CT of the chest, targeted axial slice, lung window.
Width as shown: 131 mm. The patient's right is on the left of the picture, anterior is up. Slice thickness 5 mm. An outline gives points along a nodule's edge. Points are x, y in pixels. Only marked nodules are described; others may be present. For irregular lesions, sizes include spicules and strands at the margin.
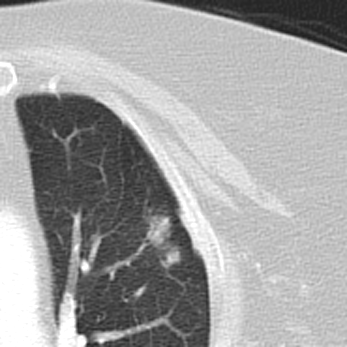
Description: A solid nodule is seen in the lung; it measures about 20 by 12 mm on this slice. Its edge follows 152,218 146,228 146,238 153,245 165,250 169,265 179,263 179,250 170,246 172,223 169,217.